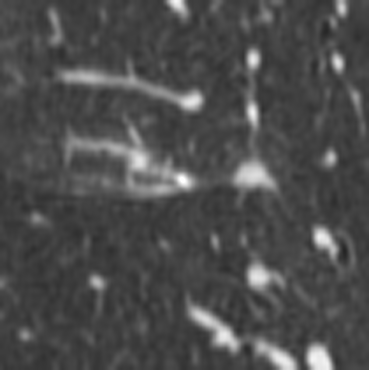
CT of the lungs, magnified coronal reformatted image, lung window.
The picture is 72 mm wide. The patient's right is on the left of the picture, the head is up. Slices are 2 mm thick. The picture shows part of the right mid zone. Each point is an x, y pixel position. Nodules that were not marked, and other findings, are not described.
There is a solid pulmonary nodule in the right mid zone, measuring about 8 mm. It lies at (253, 174).